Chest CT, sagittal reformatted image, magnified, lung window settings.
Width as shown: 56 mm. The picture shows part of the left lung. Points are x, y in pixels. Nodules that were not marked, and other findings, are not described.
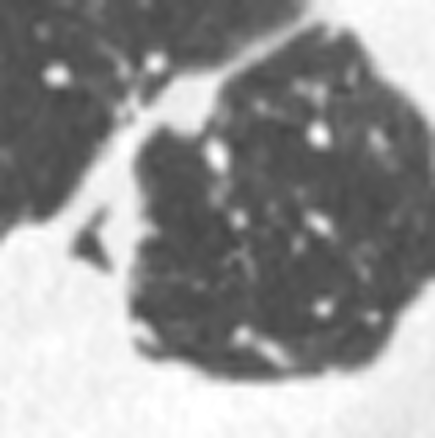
FINDINGS: This plane shows a solid pulmonary nodule of about 8 mm in the left lung. It is of uniform soft-tissue density and hides the vessels within it. Location on the image: (124, 222).
Conclusion: Solid pulmonary nodule in the left lung, 8 mm in average diameter.